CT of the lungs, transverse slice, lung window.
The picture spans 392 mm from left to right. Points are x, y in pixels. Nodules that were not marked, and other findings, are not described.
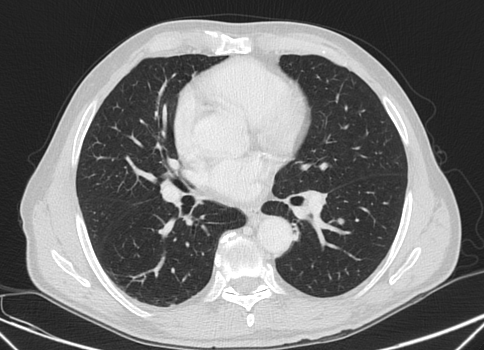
Description: There is a nodule in the left mid lung, surrounded by aerated lung, measuring about 7 mm. Location on the image: (341, 221).